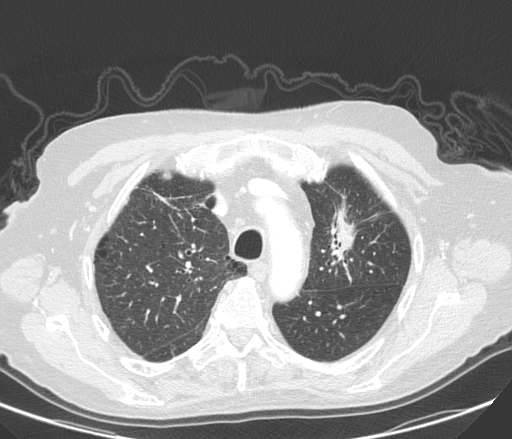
Thoracic CT, axial slice, lung window (level -600, width 1500 HU).
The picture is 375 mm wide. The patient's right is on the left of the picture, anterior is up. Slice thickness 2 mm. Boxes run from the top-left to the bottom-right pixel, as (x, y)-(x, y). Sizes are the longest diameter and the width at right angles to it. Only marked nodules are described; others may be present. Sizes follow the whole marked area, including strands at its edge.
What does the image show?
Solid lung mass in the left upper lung, about 35 by 14 mm.
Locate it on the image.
Location on the image: (336, 211)-(353, 258).